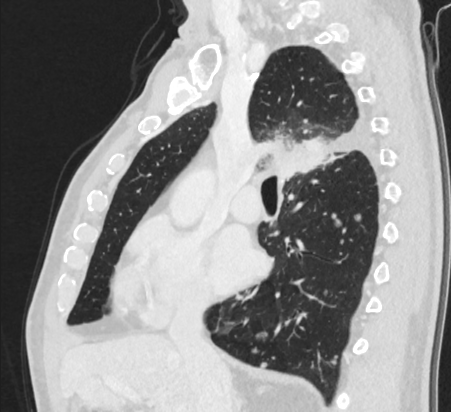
Chest CT with intravenous contrast, sagittal reformatted image, lung window settings.
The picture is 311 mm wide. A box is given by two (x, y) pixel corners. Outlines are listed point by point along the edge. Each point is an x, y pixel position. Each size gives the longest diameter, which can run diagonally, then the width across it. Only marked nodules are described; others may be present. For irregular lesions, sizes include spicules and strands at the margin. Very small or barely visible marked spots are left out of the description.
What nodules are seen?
At least two lesions are seen on this plane. (1) 50 by 26 mm group of merging nodules or irregular mass in the upper lobe, outline (343, 156) (324, 151) (323, 138) (303, 139) (299, 144) (281, 147) (273, 156) (272, 168) (279, 171) (281, 180) (286, 180) (297, 172). (2) 10 by 5 mm cluster of touching nodules or irregular nodule in the mid zone, posterior, within (331, 213)-(341, 224).